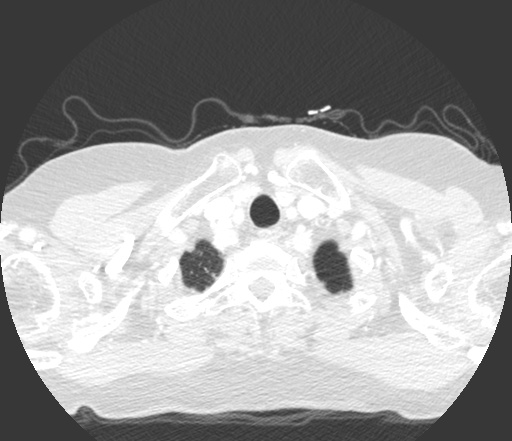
CT of the lungs, contrast-enhanced, six axial slices from top to bottom, lung window settings.
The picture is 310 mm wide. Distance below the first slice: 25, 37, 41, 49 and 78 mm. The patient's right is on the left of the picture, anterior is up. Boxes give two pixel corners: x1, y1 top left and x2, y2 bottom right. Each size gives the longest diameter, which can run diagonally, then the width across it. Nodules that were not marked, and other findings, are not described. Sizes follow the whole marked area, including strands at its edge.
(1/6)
No nodule is marked on this slice.
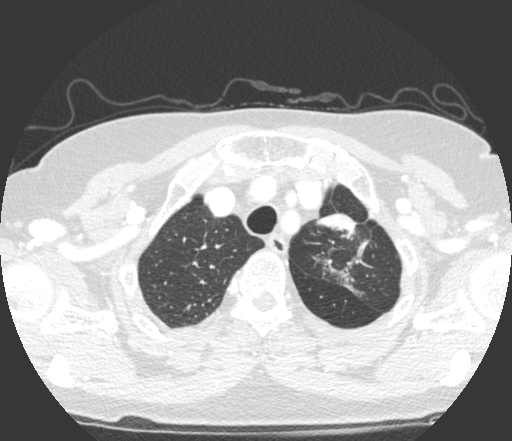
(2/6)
This slice shows a solid lung mass of about 2.3 x 1.4 cm in the left upper lobe. It is larger on the slices below. It lies within x1=318 y1=214 x2=355 y2=237.
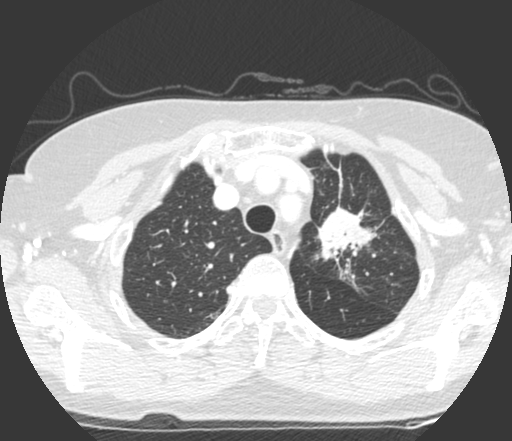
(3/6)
About 3.6 x 2.9 cm here. This is its widest level. It is dense throughout, with no ground-glass part. Location on the image: x1=319 y1=207 x2=372 y2=258.
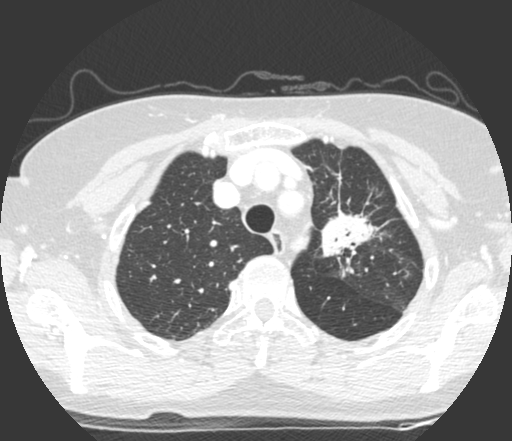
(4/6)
The lung mass measures about 3.4 x 2.3 cm here. Location on the image: x1=322 y1=212 x2=372 y2=255.
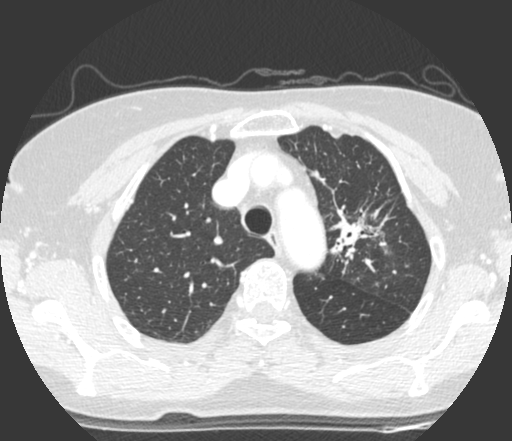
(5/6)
It measures about 2.6 x 1.7 cm on this slice. This slice passes near its lower edge. Position: x1=331 y1=210 x2=361 y2=252.
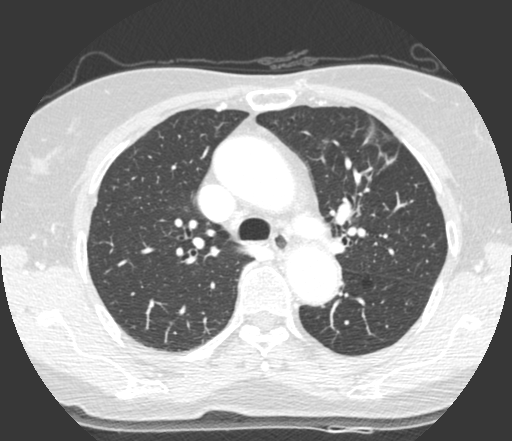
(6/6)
No marked nodule on this slice.
Conclusion: Solid lung mass in the left upper lobe. It is 3.6 x 2.9 cm at its widest and spans 31 mm craniocaudally.